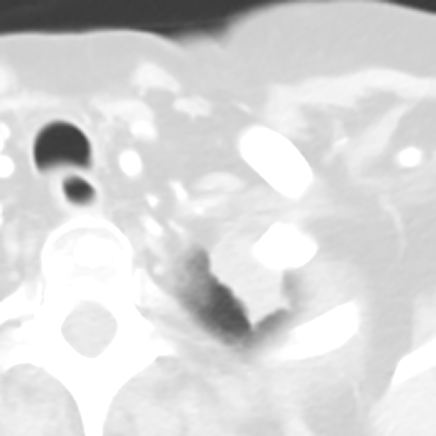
CT of the lungs, series of seven magnified axial images, cranial to caudal, lung window settings.
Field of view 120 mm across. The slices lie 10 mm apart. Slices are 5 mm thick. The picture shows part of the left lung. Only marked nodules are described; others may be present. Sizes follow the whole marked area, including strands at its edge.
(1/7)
There is a solid lung mass in the left lung, measuring about 25 x 18 mm.
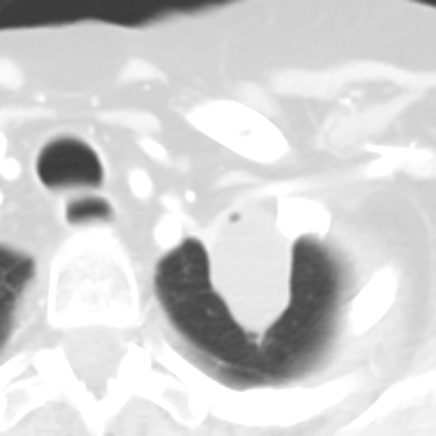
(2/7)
About 34 x 23 mm here.
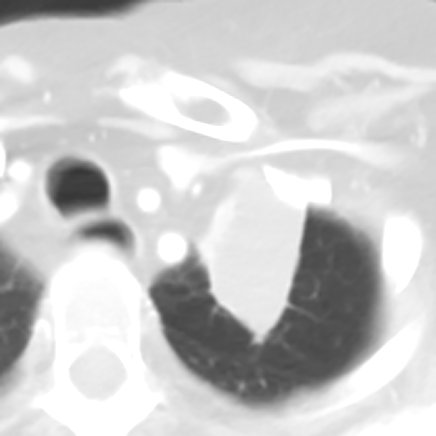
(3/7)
The lung mass measures about 46 x 30 mm here. It is of uniform soft-tissue density and hides the vessels within it.
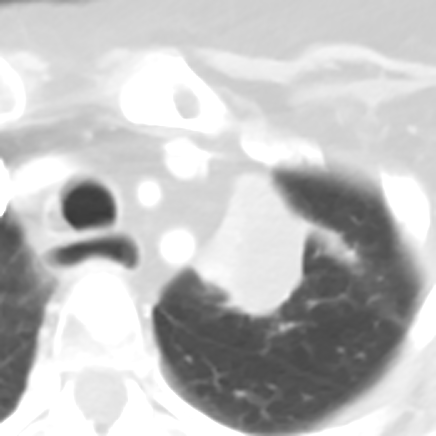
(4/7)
At this level it is about 39 x 34 mm.
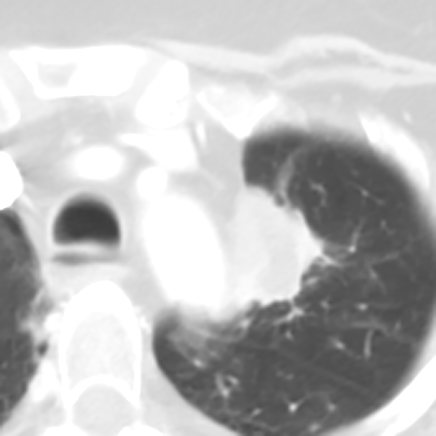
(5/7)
It measures about 33 x 24 mm on this slice.
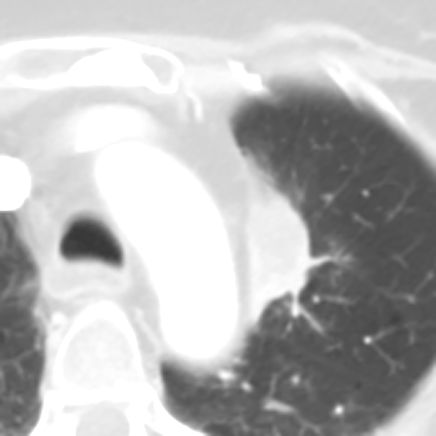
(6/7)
It measures about 36 x 18 mm on this slice.
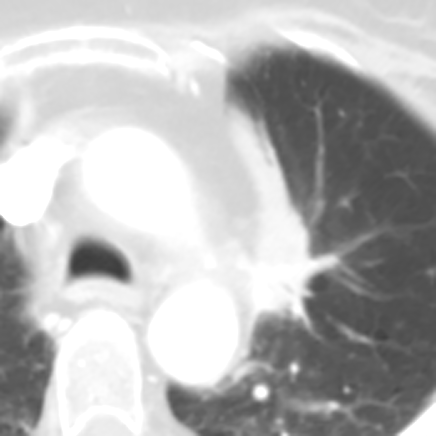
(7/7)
It measures about 56 x 19 mm on this slice.
Impression: Solid lung mass in the left lung, up to 56 mm on these images.